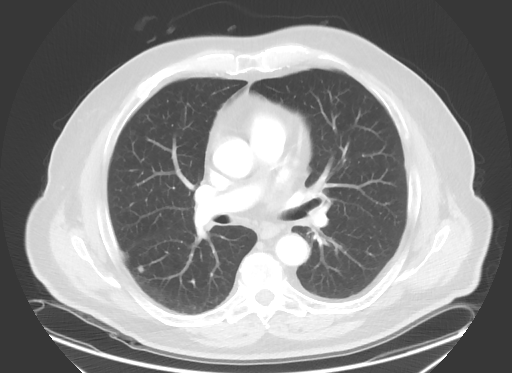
CT of the lungs with intravenous contrast, an overview slice, then enlarged views.
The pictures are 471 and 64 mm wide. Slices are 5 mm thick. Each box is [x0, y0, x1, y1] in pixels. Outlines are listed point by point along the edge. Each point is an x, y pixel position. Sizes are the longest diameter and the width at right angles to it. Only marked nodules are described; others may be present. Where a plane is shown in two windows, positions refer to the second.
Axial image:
A pulmonary nodule is seen in the mid zone of the right lung, posterior, close to the pleura; it measures about 0.8 x 0.6 cm on this slice. Its bounding box is [138, 265, 144, 273].
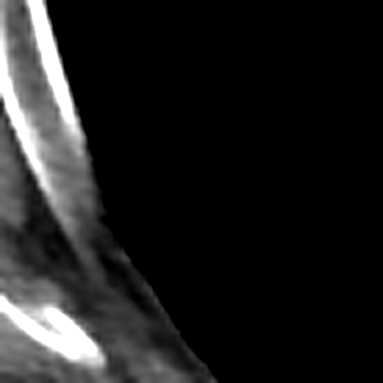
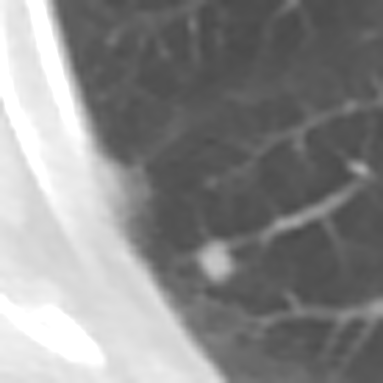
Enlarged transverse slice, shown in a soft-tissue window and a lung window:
Pulmonary nodule in the right mid lung, peripheral, about 0.8 x 0.6 cm. Outline: 219,239 201,251 200,268 207,281 226,288 237,269 226,241.
Impression: Pulmonary nodule in the right mid zone, up to 0.8 cm on these images.